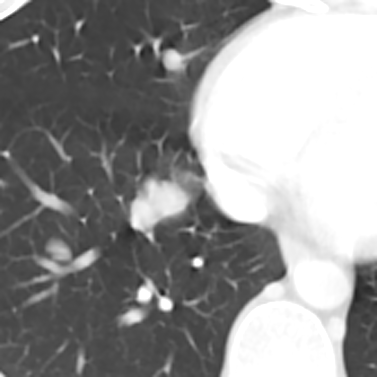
CT of the lungs, six magnified axial slices from top to bottom, lung window (level -550, width 1400 HU).
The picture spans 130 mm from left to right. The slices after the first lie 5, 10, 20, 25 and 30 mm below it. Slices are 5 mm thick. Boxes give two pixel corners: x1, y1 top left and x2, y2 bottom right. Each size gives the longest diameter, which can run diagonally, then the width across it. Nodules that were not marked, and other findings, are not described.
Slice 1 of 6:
This slice shows three pulmonary nodules. (1) Nodule, 1.0 x 0.7 cm, away from the chest wall, within x1=50 y1=242 x2=73 y2=263. (2) Solid nodule, 2.2 x 1.7 cm, within x1=131 y1=172 x2=191 y2=227. (3) 0.9 x 0.6 cm nodule, within x1=165 y1=48 x2=182 y2=71.
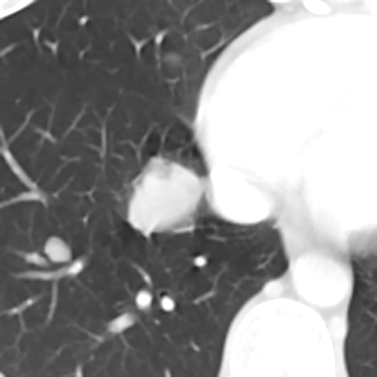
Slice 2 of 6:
This slice shows two pulmonary lesions. (1) Nodule, 1.0 x 1.0 cm, surrounded by aerated lung, within x1=47 y1=237 x2=75 y2=263. (2) Solid mass, 3.0 x 2.8 cm, within x1=124 y1=158 x2=202 y2=232.
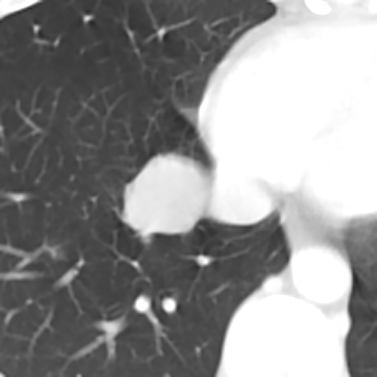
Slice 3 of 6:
A solid mass is seen in the lung; it measures about 3.3 x 2.9 cm on this slice. It is dense throughout, with no ground-glass part. Position: x1=126 y1=154 x2=213 y2=236.
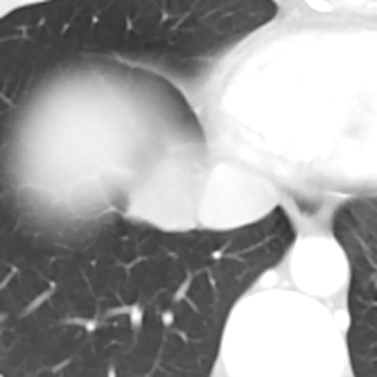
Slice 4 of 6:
A solid mass is seen in the lung; it measures about 3.8 x 2.8 cm on this slice. Location on the image: x1=122 y1=140 x2=209 y2=232.
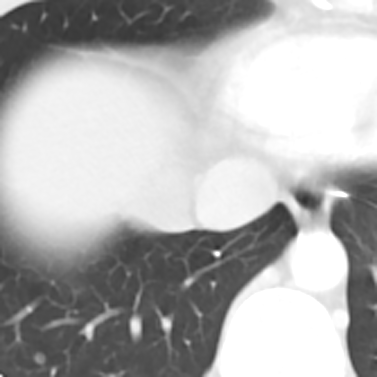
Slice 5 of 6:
This slice shows two pulmonary nodules. (1) Nodule, 0.5 x 0.4 cm, within x1=36 y1=352 x2=46 y2=364. (2) 2.8 x 2.4 cm solid nodule, within x1=122 y1=163 x2=193 y2=232.
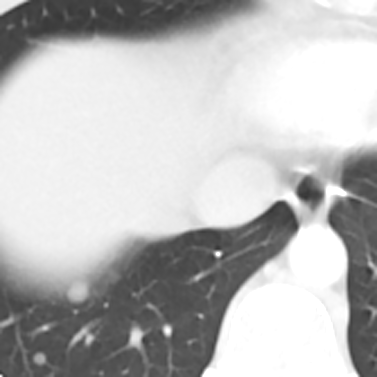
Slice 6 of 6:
Three nodules are seen on this slice. (1) Nodule, 0.4 x 0.4 cm, within x1=36 y1=354 x2=46 y2=365. (2) 0.8 x 0.6 cm nodule, within x1=70 y1=282 x2=87 y2=302. (3) Solid nodule, 2.0 x 1.0 cm, within x1=133 y1=210 x2=190 y2=236.
IMPRESSION: These slices show multiple lesions.